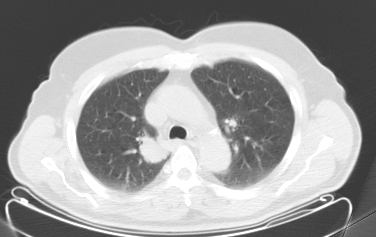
Chest CT, axial slice, lung window.
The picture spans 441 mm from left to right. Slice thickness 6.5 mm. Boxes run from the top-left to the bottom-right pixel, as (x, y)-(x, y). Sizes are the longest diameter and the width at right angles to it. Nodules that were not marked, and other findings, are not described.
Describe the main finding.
There is a solid mass in the right upper lobe, abutting the mediastinal or hilar structures, measuring about 4.3 x 3.1 cm.
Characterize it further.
It is of uniform soft-tissue density and hides the vessels within it.
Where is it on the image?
It lies within (137, 134)-(169, 164).
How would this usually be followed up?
A lung mass over 3 cm is treated as cancer until proven otherwise and usually needs PET/CT and tissue sampling.